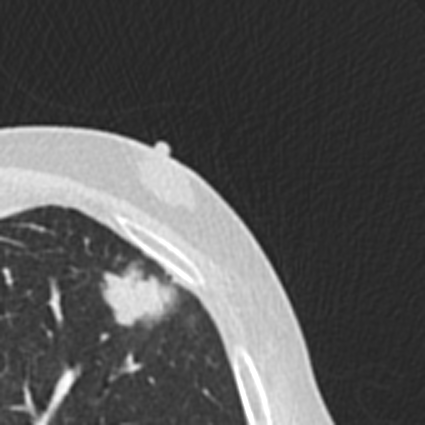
CT of the lungs, series of eight magnified axial images, cranial to caudal, lung window (level -500, width 1500 HU).
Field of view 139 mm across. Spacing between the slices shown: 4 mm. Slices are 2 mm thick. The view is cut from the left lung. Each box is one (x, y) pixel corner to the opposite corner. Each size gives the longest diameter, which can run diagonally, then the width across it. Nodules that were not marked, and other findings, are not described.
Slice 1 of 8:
Solid mass in the left lung, about 20 by 16 mm. It is larger on the slices below. Location on the image: (108, 274) to (166, 321).
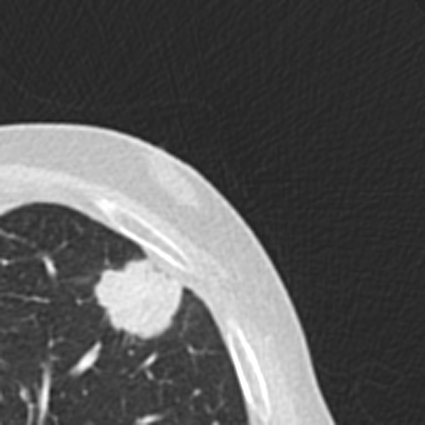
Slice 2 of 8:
At this level it is about 28 by 24 mm. It lies within (98, 260) to (181, 334).
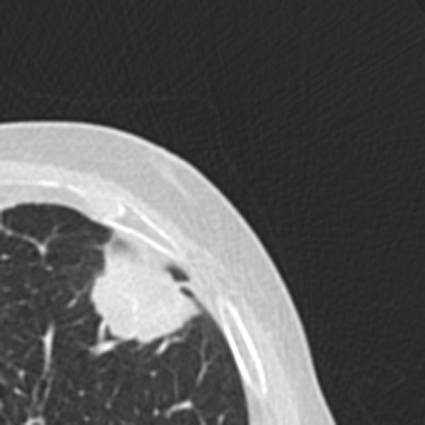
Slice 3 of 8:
At this level it is about 39 by 33 mm. Location on the image: (88, 233) to (201, 339).
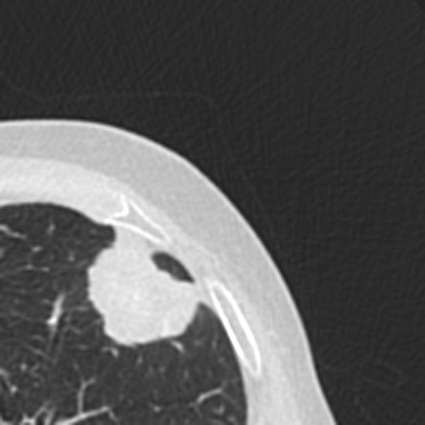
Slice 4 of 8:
It measures about 40 by 32 mm on this slice. It is dense throughout, with no ground-glass part. Location on the image: (90, 225) to (199, 343).
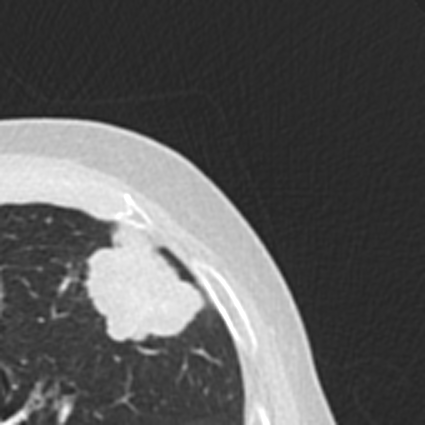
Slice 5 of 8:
About 41 by 33 mm here. It lies within (88, 223) to (204, 339).
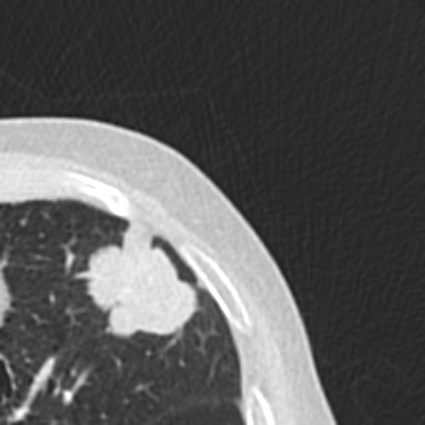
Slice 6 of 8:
About 37 by 31 mm here. Position: (88, 225) to (194, 334).
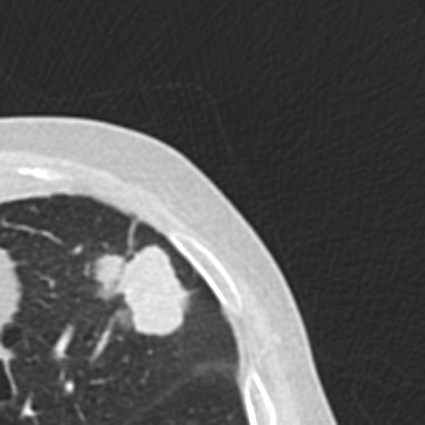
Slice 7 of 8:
At this level it is about 29 by 20 mm. Location on the image: (120, 250) to (184, 336).
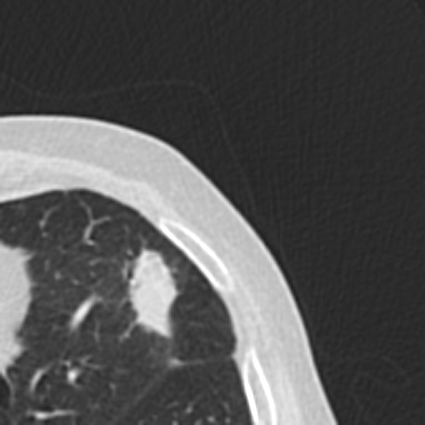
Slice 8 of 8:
The mass measures about 27 by 14 mm here. It is larger on the slices above. Position: (133, 253) to (174, 331).
Conclusion: Solid mass in the left lung. It has a volume of about 18 mL and a craniocaudal extent of 33 mm.